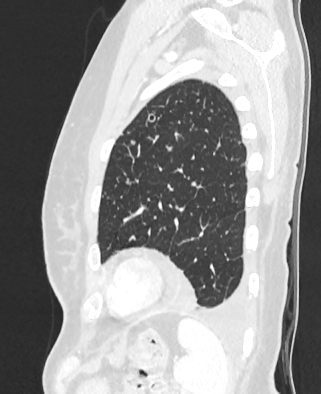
CT of the chest, contrast-enhanced, sagittal reconstruction, lung window.
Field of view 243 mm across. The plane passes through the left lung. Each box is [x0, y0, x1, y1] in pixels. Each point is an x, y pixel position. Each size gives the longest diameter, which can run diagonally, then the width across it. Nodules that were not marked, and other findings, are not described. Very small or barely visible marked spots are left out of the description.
Findings: At least five nodules are seen on this plane. (1) Lung nodule, 0.5 x 0.5 cm, in the left lung, within [130, 140, 136, 144]. (2) Lung nodule, 0.7 x 0.6 cm, in the left upper lobe, within [148, 114, 155, 121]. (3) Lung nodule, 0.5 x 0.4 cm, in the left lung, within [166, 145, 172, 149]. (4) 0.3 x 0.3 cm lung nodule in the left upper lung, at (212, 110). (5) Lung nodule, 0.4 x 0.3 cm, in the left lung, posteriorly, at (239, 143).
Conclusion: Multiple pulmonary nodules, up to 0.7 cm here.